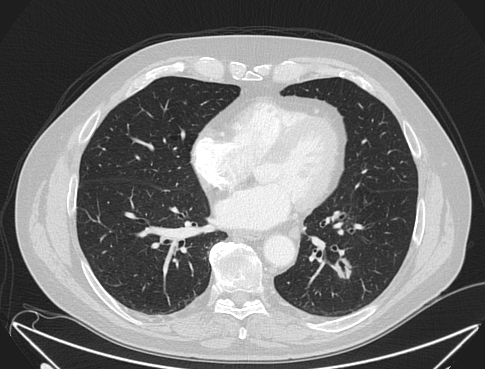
CT of the chest with intravenous contrast, transverse slice, lung window settings.
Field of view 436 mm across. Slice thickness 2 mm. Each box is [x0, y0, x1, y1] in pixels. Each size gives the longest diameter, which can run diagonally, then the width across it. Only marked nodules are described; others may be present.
Description: A solid pulmonary nodule is seen in the left lower lobe, posteriorly, surrounded by aerated lung; it measures about 21 x 14 mm on this slice. Location on the image: [336, 259, 351, 279].